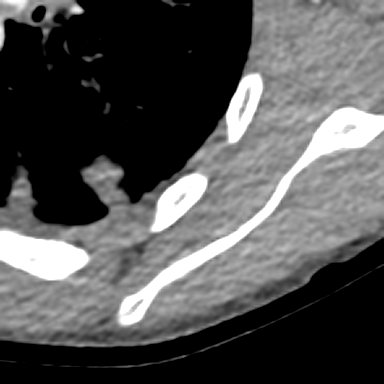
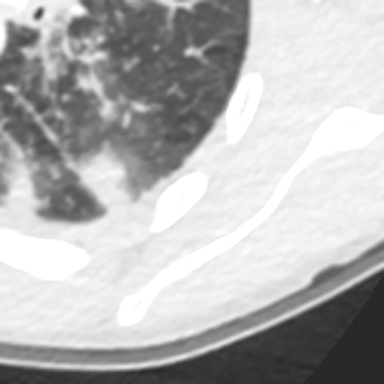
Chest CT, axial slice, magnified, mediastinal window, then lung window.
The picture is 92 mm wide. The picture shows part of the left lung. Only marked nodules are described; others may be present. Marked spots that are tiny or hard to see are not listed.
On this image: There is a lesion in the left lung, measuring about 17 by 12 mm.
Impression: Left lung: lesion, 17 mm.